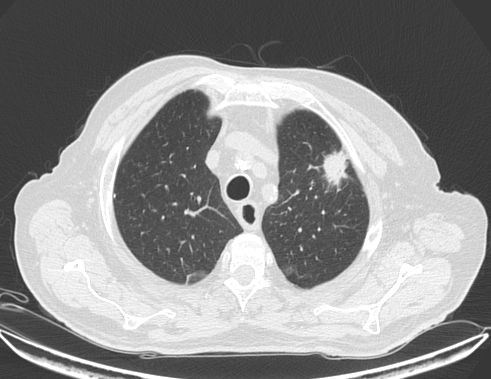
Chest CT, non-contrast, whole-chest slice followed by magnified views.
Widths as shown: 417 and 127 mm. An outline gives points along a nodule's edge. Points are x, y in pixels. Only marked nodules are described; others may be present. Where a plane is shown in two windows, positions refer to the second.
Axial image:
There is a solid mass in the left upper lobe, abutting the pleura, measuring about 36 x 24 mm. Its edge follows 334,148 329,154 324,155 322,166 324,178 330,188 339,189 342,180 348,177 346,168 349,161 343,149.
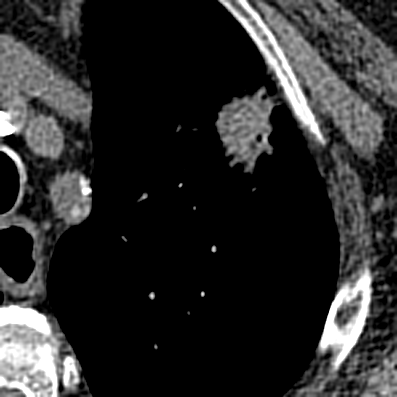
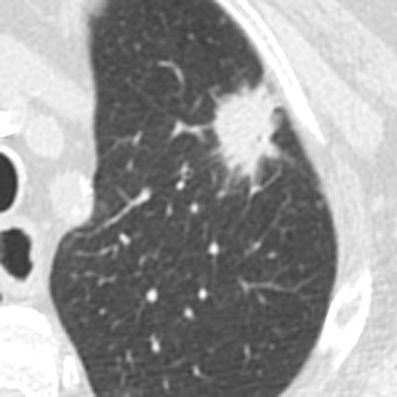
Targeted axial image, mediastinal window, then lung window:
About 36 x 24 mm here. Its outline runs through 244,77 230,93 216,97 211,127 216,137 216,158 232,184 257,188 263,181 266,163 281,156 276,132 284,113 281,99 267,80 255,83.
IMPRESSION: Solid mass in the left upper lobe, up to 36 mm on these images.